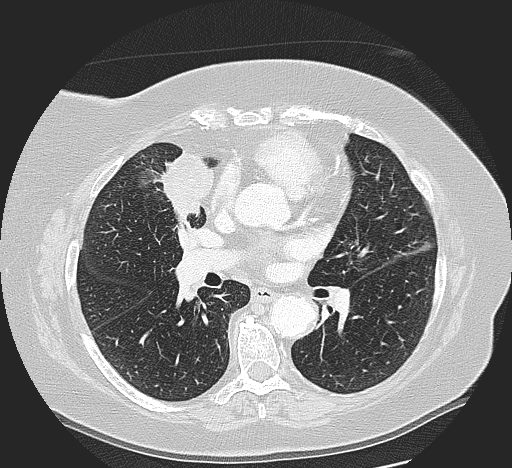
Chest CT, contrast-enhanced, transverse slice, lung window settings.
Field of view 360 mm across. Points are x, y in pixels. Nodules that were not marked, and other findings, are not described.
This slice shows a solid lung mass of about 50 by 36 mm in the right mid zone, anteriorly, against the mediastinum or hilum. It is of uniform soft-tissue density and hides the vessels within it. Location on the image: (187, 181).